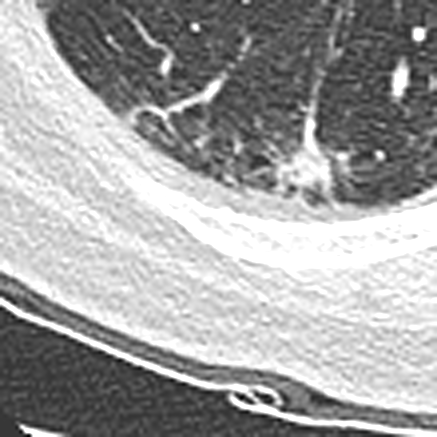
Thoracic CT, six enlarged axial slices from top to bottom, lung window.
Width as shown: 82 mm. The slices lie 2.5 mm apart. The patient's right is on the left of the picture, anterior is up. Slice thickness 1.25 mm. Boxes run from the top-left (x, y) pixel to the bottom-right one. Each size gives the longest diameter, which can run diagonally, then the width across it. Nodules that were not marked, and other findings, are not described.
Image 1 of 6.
A solid nodule is seen in the lung; it measures about 10 by 9 mm on this slice. This slice passes near its upper edge. Position: (290, 147) to (333, 194).
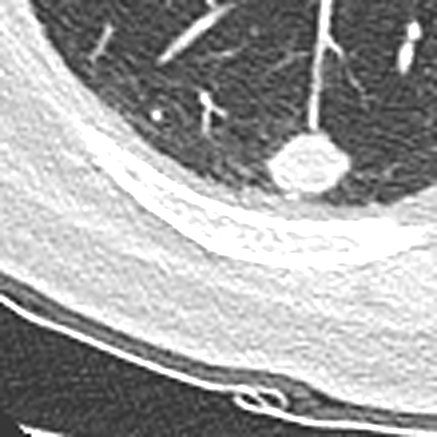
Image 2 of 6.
This slice shows a solid nodule of about 16 by 12 mm in the lung, against the costal pleura. It lies within (270, 135) to (353, 198).
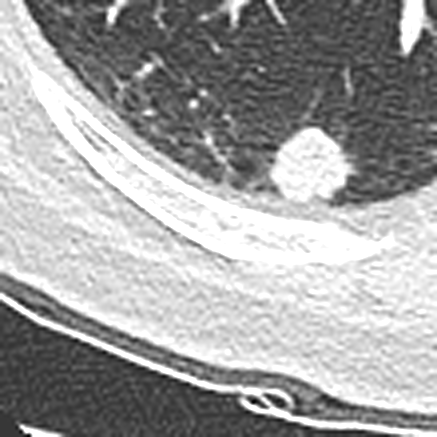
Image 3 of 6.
There is a solid nodule in the lung, in contact with the chest wall pleura, measuring about 16 by 14 mm. It is of uniform soft-tissue density and hides the vessels within it. Position: (274, 127) to (357, 206).
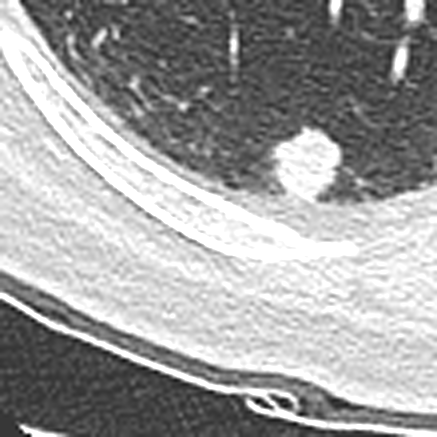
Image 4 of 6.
This slice shows a solid nodule of about 15 by 13 mm in the lung, abutting the pleura. Its bounding box is (274, 127) to (341, 206).
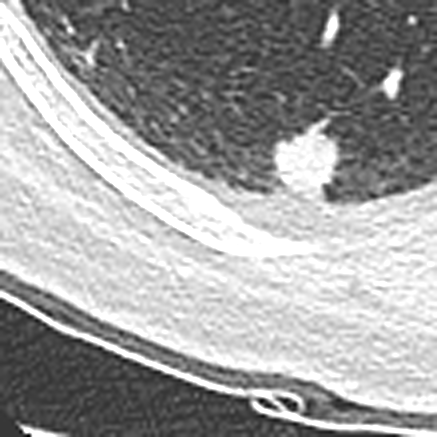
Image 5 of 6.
Solid nodule in the lung, abutting the pleura, about 14 by 12 mm. Position: (274, 127) to (341, 198).
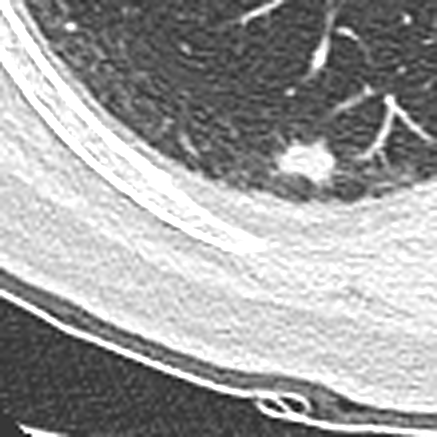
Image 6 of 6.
There is a solid nodule in the lung, measuring about 11 by 10 mm. It is larger on the slices above. Its bounding box is (278, 139) to (336, 189).
Summary: Solid nodule in the lung. It has a volume of about 1.8 mL and a craniocaudal extent of 16 mm.